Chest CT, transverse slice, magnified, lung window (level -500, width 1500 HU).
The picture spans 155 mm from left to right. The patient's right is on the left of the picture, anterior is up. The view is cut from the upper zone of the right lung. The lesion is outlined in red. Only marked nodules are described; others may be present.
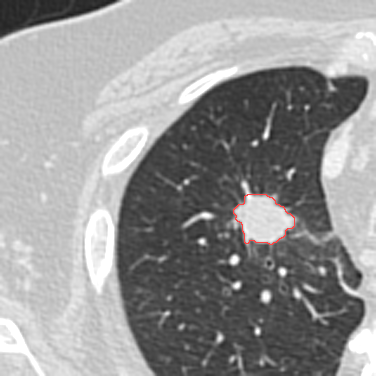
Findings: This slice shows a solid lung mass of about 25 x 20 mm in the right upper lung, surrounded by aerated lung. It is dense throughout, with no ground-glass part.